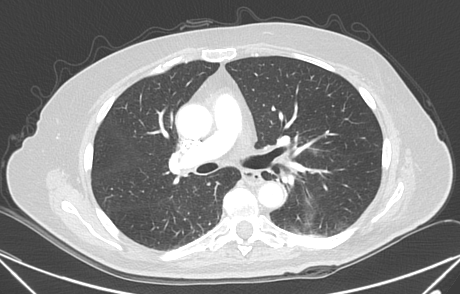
Thoracic CT with intravenous contrast, series of seven axial images, cranial to caudal, lung window.
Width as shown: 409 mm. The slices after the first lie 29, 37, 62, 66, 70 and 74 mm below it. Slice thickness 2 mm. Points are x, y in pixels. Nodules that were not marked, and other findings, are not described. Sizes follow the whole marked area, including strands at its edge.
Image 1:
This slice shows a lung nodule of about 0.5 x 0.4 cm in the mid zone of the right lung, surrounded by aerated lung. It lies at (209, 184).
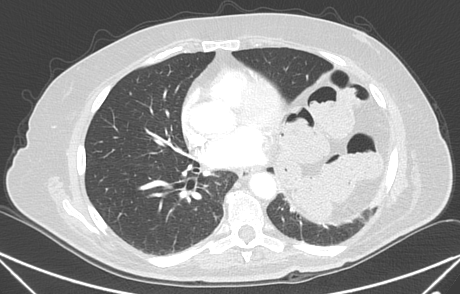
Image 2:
Lung nodule in the right lung, posterior, surrounded by aerated lung, about 0.4 x 0.3 cm. Location on the image: (195, 209).
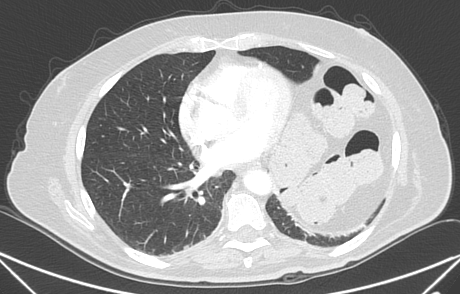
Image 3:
This slice shows two pulmonary nodules. (1) Lung nodule, 0.4 x 0.3 cm, in the lower zone of the right lung, away from the chest wall, at (154, 179). (2) 0.6 x 0.4 cm solid lung nodule in the right lower lung, posteriorly, at (188, 246).
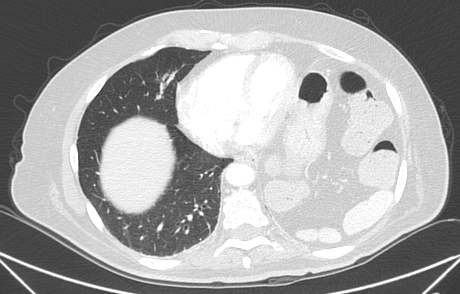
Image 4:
Elongated, band-like lesion in the right basal zone, anteriorly, about 3.2 x 1.0 cm. Location on the image: (167, 78).
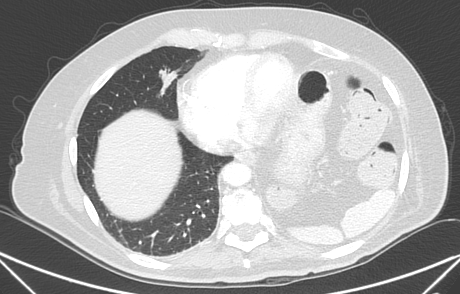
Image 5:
Cluster of touching nodules or irregular nodule in the basal zone of the right lung, anterior, about 2.9 x 1.6 cm. Location on the image: (167, 79).
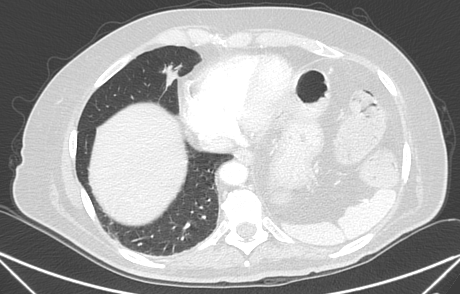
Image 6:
There is a cluster of touching nodules or irregular nodule in the right basal zone, anteriorly, measuring about 2.9 x 1.6 cm. It lies at (171, 74).
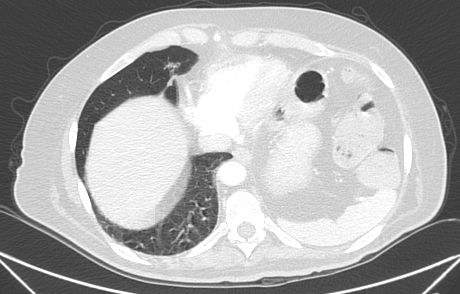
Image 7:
This slice shows at least two nodules. (1) 1.2 x 0.6 cm cluster of touching nodules or irregular nodule in the basal zone of the right lung, anteriorly, at (173, 77). (2) Solid lung nodule, 1.3 x 0.9 cm, in the basal zone of the right lung, anteriorly, at (172, 67).
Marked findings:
These slices show multiple lesions in the right lung.